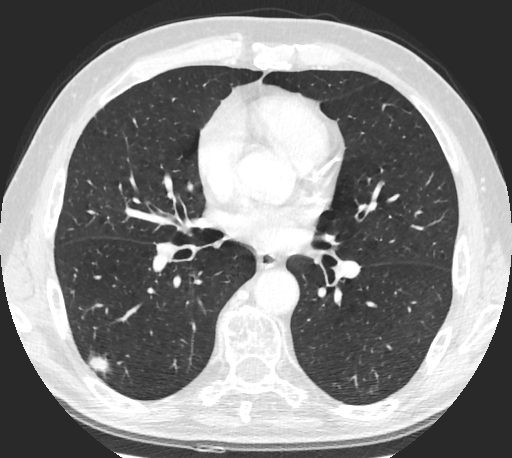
Chest CT with intravenous contrast, transverse slice, lung window settings.
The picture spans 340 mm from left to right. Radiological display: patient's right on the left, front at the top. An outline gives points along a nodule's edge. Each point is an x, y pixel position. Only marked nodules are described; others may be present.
This slice shows a solid nodule of about 12 by 10 mm in the right lung, posterior. Outline: 106,358 94,359 90,363 95,368 105,370.